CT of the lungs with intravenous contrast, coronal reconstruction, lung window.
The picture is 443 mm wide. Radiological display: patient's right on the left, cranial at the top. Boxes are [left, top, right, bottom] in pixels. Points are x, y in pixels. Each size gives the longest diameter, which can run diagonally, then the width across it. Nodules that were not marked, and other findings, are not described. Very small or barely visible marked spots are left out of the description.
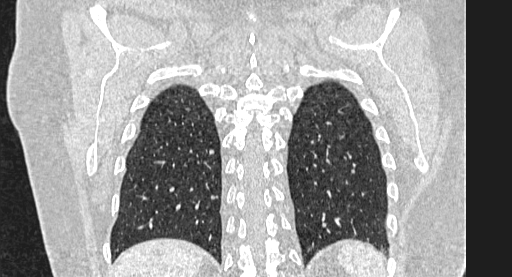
Description: This plane shows at least four nodules. (1) Nodule, 5 mm, in the right lung, at (212, 152). (2) 7 by 5 mm nodule, within [211, 195, 218, 199]. (3) Nodule, 4 mm, in the left mid zone, at (313, 141). (4) Nodule, 3 mm, in the mid zone of the left lung, at (317, 126).
Conclusion: Multiple pulmonary nodules in both lungs, up to 7 mm here.